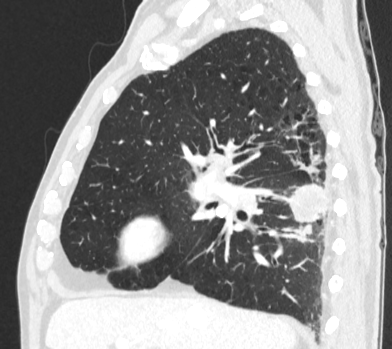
CT of the chest with intravenous contrast, sagittal reconstruction, lung window (level -550, width 1400 HU).
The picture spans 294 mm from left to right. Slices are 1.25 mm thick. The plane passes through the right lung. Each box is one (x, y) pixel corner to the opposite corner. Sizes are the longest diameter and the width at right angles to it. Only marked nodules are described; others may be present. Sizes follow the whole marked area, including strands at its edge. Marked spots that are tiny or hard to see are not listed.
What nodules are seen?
This plane shows at least two lesions. (1) 5.0 x 3.4 cm irregular mass or group of merging nodules in the mid zone of the right lung, posteriorly, within (282, 181) to (331, 241). (2) Irregular nodule or cluster of touching nodules, 2.2 x 2.1 cm, in the mid zone of the right lung, posteriorly, within (294, 149) to (323, 175).